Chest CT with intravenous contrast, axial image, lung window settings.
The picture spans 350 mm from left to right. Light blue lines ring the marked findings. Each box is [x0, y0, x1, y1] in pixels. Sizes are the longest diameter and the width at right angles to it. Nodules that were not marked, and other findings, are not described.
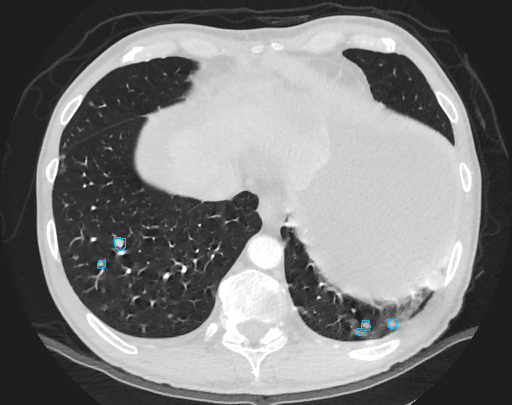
On this image: This slice shows at least four nodules. (1) Nodule, 0.5 x 0.4 cm, in the right lower lung, posteriorly, surrounded by aerated lung, within [98, 261, 104, 267]. (2) Nodule, 0.9 x 0.8 cm, in the right lower lung, away from the chest wall, within [115, 238, 124, 249]. (3) Irregular nodule or cluster of touching nodules, 1.1 x 0.7 cm, in the left lower zone, posteriorly, within [356, 321, 369, 334]. (4) Nodule, 0.6 x 0.6 cm, in the lower zone of the left lung, posteriorly, within [388, 320, 396, 327].
Impression: Multiple pulmonary nodules in both lungs, up to 1.1 cm here.